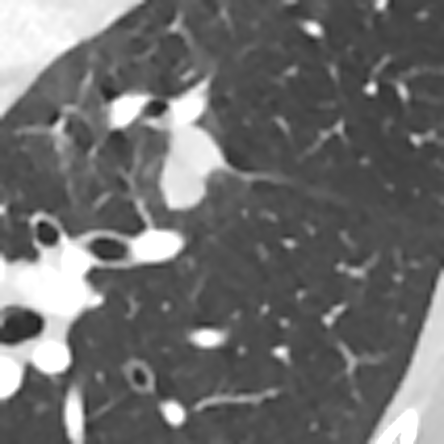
CT of the lungs, axial image, magnified, lung window.
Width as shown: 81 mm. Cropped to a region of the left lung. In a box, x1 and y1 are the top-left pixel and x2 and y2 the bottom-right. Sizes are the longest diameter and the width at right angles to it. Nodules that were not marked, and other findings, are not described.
Description: This slice shows a solid pulmonary nodule of about 16 x 11 mm in the left lung, surrounded by aerated lung. It is dense throughout, with no ground-glass part. It lies within x1=163 y1=130 x2=228 y2=213.
Summary: 16 mm solid pulmonary nodule in the left lung.